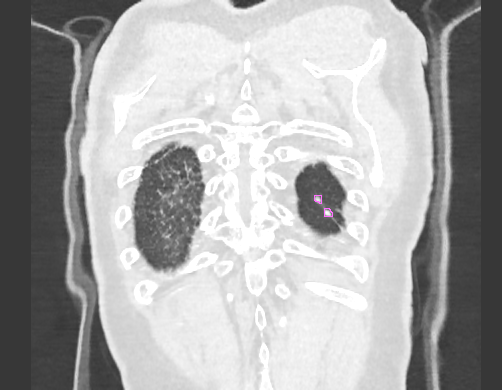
Thoracic CT, coronal reformatted image, lung window settings.
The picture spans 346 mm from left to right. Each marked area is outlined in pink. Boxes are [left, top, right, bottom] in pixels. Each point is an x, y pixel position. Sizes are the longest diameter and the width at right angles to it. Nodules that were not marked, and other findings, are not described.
Description: There are two pulmonary nodules on this plane. (1) 0.5 x 0.4 cm nodule in the mid zone of the left lung, at (318, 198). (2) Nodule, 0.6 x 0.4 cm, in the left lung, within [325, 209, 331, 215].
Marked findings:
Two pulmonary nodules in the left lung, the largest 0.6 cm on this plane.